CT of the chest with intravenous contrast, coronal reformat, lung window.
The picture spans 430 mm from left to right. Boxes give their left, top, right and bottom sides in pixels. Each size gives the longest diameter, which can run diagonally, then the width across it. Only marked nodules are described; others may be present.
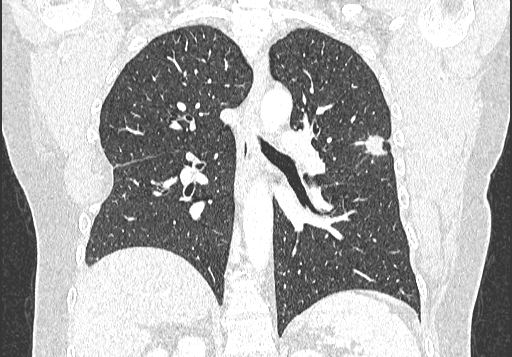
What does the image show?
There is a solid nodule in the left mid zone, measuring about 21 by 18 mm.
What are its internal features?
It is of uniform soft-tissue density and hides the vessels within it.
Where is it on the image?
It lies within left=366, top=135, right=386, bottom=155.